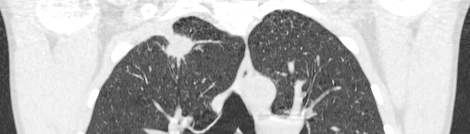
CT of the chest, coronal reformatted image, lung window (level -600, width 1500 HU).
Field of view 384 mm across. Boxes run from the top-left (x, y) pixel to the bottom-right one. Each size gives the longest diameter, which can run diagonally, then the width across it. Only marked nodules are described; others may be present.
On this image: An irregular solid lung nodule is seen in the right lung; it measures about 29 x 20 mm on this plane. It is dense throughout, with no ground-glass part. Location on the image: (161, 34) to (195, 58).
IMPRESSION: 29 mm solid lung nodule in the right lung.